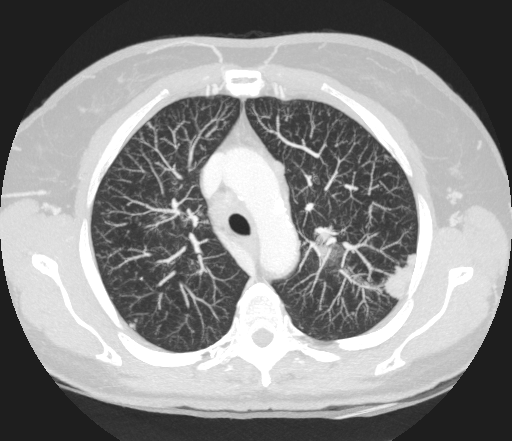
Chest CT, axial MIP over 12 mm, lung window.
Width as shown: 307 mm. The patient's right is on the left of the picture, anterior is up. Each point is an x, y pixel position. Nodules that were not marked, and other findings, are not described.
Description: This projection shows two pulmonary lesions. (1) 5 mm nodule in the right upper zone, posteriorly, at (131, 325). (2) 31 x 15 mm solid mass in the upper zone of the left lung, posterior, at (398, 285).
Conclusion: Two pulmonary lesions, one in each lung, the largest 31 mm on this projection.